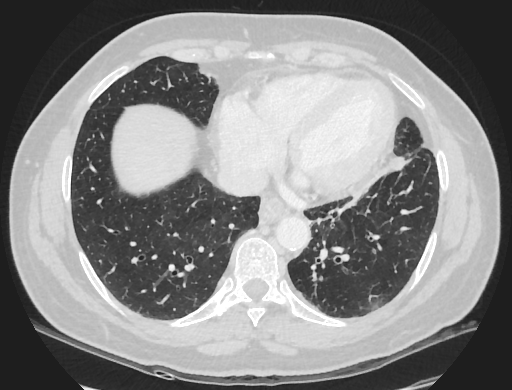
Thoracic CT with intravenous contrast, four axial slices from top to bottom, lung window (level -450, width 1500 HU).
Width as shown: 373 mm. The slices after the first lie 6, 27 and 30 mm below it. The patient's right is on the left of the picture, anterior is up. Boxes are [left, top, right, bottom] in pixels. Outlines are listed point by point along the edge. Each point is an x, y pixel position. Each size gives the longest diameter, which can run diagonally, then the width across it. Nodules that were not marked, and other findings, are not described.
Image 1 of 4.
There is a solid nodule in the lower zone of the left lung, measuring about 17 by 11 mm. Its edge follows 389,167 392,170 400,171 408,163 411,162 411,159 406,160 404,157 392,158 389,162.
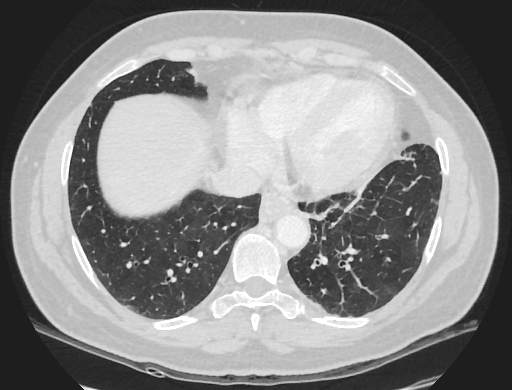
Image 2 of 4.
No nodule is recorded at this level.
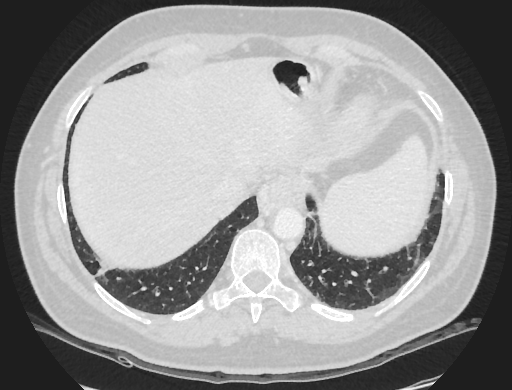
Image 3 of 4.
No marked nodule on this slice.
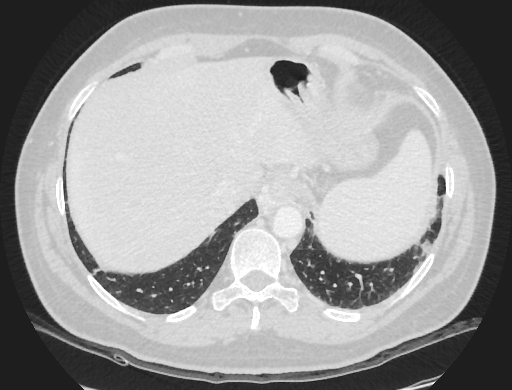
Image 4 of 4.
A solid nodule is seen in the left lower zone; it measures about 11 by 8 mm on this slice. It is dense throughout, with no ground-glass part. Its bounding box is [421, 239, 431, 253].
Impression: Two nodules are seen on these slices in the left lung.